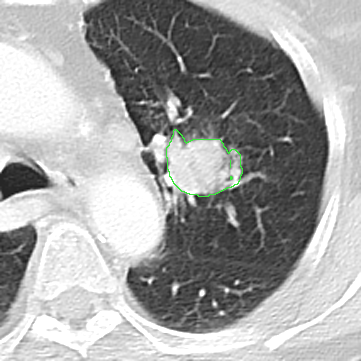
CT of the lungs, magnified transverse slice, lung window (level -500, width 1500 HU).
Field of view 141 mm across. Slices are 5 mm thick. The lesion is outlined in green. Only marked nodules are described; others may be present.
{"findings": "A solid mass is seen in the lung; it measures about 3.1 x 2.4 cm on this slice.", "appearance": "It is of uniform soft-tissue density and hides the vessels within it."}